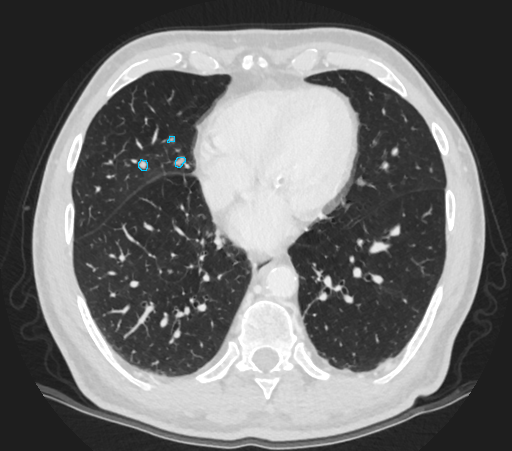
Chest CT, transverse slice, lung window.
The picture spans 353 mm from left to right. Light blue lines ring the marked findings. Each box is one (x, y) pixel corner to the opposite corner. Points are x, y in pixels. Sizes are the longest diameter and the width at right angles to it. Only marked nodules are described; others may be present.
{"findings": "This slice shows three pulmonary nodules. (1) 0.7 x 0.5 cm pulmonary nodule in the right lower lung, surrounded by aerated lung, within (139, 160) to (146, 169). (2) Pulmonary nodule, 0.4 x 0.3 cm, in the lower zone of the right lung, anteriorly, at (171, 138). (3) Pulmonary nodule, 0.7 x 0.5 cm, in the right lower lung, within (176, 158) to (184, 166)."}